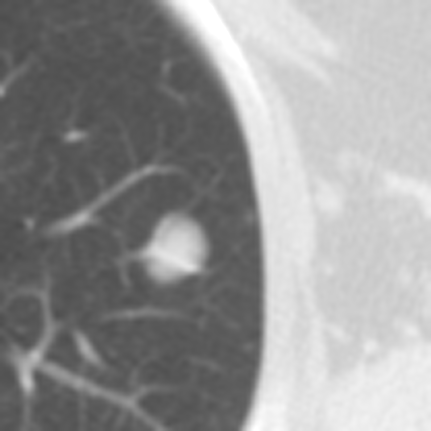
Chest CT, targeted axial slice, lung window settings.
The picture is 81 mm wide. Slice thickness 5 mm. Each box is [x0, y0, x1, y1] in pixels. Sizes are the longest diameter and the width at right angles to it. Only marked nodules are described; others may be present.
{"findings": "This slice shows a solid nodule of about 15 x 12 mm in the lung, subpleural.", "position": "[145, 215, 206, 289].", "impression": "15 mm solid nodule in the lung."}